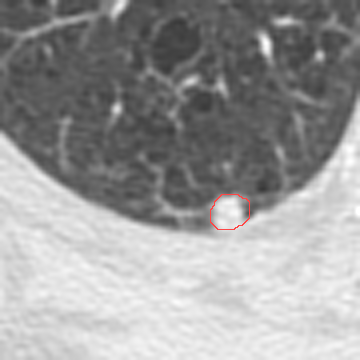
Thoracic CT, magnified axial slice, lung window settings.
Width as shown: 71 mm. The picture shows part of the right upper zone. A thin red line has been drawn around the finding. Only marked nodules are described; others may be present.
{"findings": "This slice shows a solid lung nodule of about 8 by 6 mm in the right upper lung."}